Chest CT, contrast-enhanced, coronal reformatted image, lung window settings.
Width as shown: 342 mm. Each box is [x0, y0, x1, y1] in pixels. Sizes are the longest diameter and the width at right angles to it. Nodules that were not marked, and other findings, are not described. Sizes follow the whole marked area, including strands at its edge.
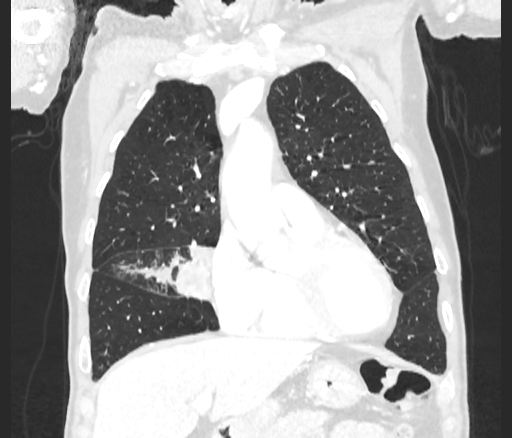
FINDINGS: This plane shows an irregular mass or group of merging nodules of about 36 by 34 mm in the right lung. Its bounding box is [173, 247, 212, 298].